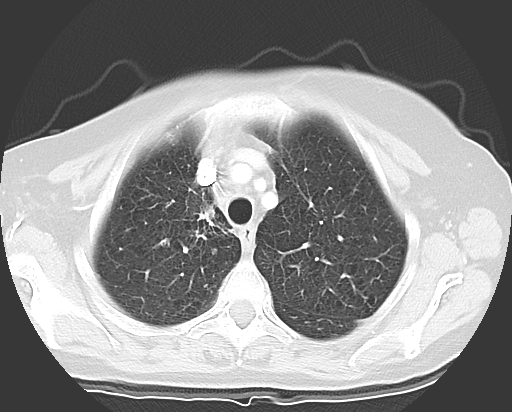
Thoracic CT, contrast-enhanced, series of four axial images, cranial to caudal, lung window settings.
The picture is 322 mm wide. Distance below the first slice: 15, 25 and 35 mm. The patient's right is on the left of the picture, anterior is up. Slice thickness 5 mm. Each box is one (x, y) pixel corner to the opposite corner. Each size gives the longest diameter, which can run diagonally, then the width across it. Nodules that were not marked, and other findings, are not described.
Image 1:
Solid lesion in the right upper lobe, against the mediastinum or hilum, about 10 by 7 mm. Location on the image: (204, 204) to (214, 218).
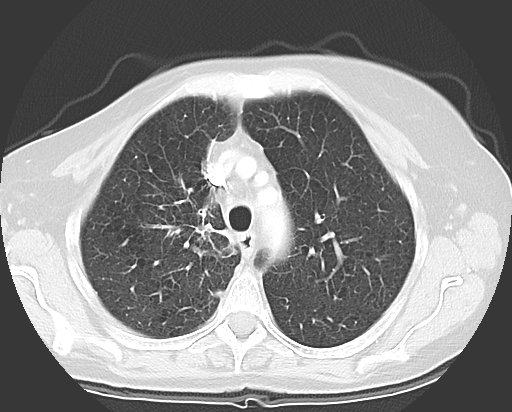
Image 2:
A nodule is seen in the right upper zone, posterior; it measures about 6 mm on this slice. It lies within (214, 290) to (223, 297).
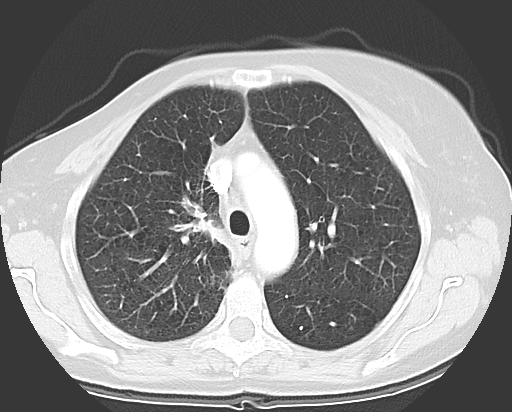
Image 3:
No nodule is marked on this slice.
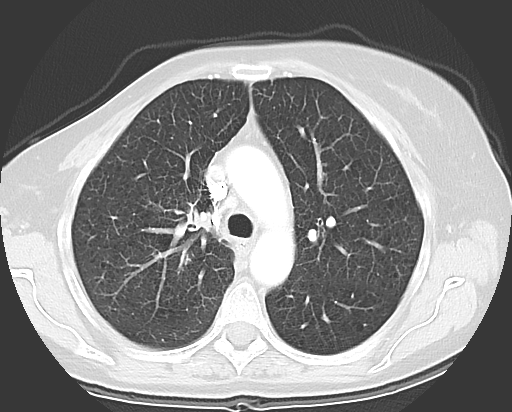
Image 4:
No nodule is marked on this slice.
Conclusion: Two nodules are seen on these slices in the right lung.